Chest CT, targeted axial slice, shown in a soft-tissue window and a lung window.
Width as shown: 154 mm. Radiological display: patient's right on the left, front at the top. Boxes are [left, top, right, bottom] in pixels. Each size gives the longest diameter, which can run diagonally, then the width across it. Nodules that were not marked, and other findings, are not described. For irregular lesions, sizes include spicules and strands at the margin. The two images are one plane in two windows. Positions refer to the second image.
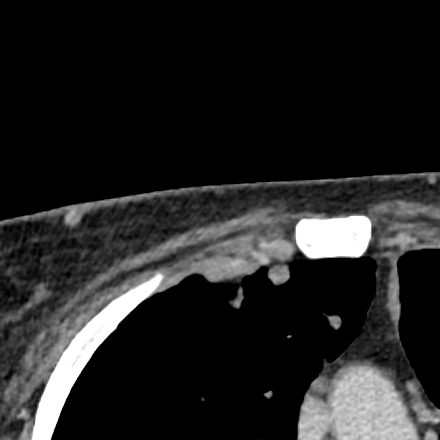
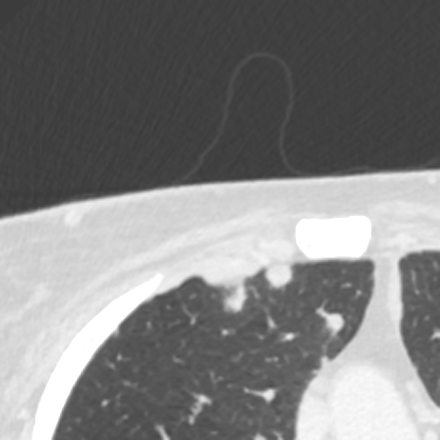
FINDINGS: This slice shows at least two lesions. (1) 32 by 18 mm irregular mass or group of merging nodules, in contact with the chest wall pleura, within [200, 261, 290, 313]. (2) 11 by 6 mm nodule, within [317, 312, 342, 333].
Impression: Multiple pulmonary lesions, up to 32 mm here.